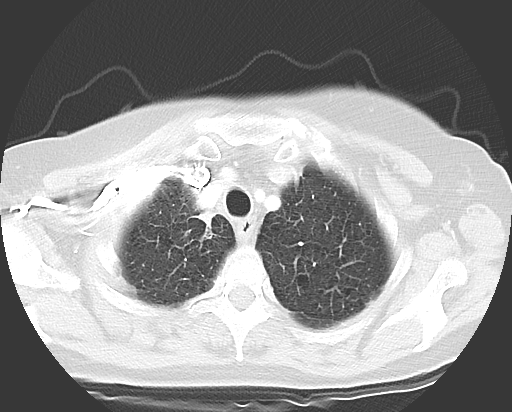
Thoracic CT, transverse slice, lung window (level -600, width 1500 HU).
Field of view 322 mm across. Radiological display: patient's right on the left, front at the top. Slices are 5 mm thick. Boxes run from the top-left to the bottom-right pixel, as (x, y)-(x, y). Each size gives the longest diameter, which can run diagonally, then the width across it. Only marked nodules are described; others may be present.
Description: There is a solid lesion in the right upper lobe, against the mediastinum or hilum, measuring about 1.1 x 1.1 cm. It lies within (198, 212)-(215, 228).
Summary: Right upper lobe: solid lesion, 1.1 cm.